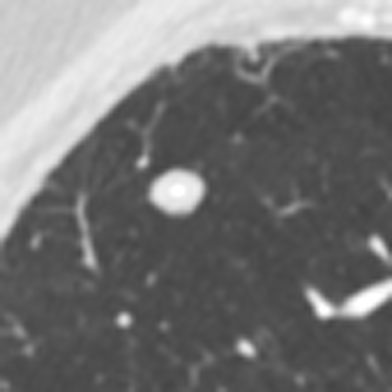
Chest CT, enlarged axial image, lung window.
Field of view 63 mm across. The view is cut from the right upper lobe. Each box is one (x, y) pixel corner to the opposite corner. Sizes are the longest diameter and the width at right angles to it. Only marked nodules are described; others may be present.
Findings: This slice shows a pulmonary nodule of about 0.8 x 0.8 cm in the right upper lobe. Position: (152, 171) to (202, 216).